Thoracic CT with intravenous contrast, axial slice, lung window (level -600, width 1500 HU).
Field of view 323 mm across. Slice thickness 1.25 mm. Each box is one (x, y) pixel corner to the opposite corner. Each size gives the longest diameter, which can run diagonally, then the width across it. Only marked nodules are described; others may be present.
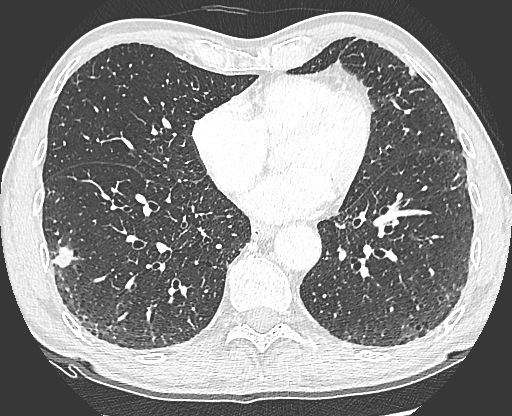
- Findings: Two nodules are seen on this slice. (1) 1.6 x 1.4 cm solid nodule in the right lower lobe, against the costal pleura, within (52, 246) to (73, 268). (2) 0.8 x 0.4 cm solid nodule in the left lung, anterior, within (409, 68) to (416, 77).
- Impression: Two pulmonary nodules, one in each lung, the largest 1.6 cm on this slice.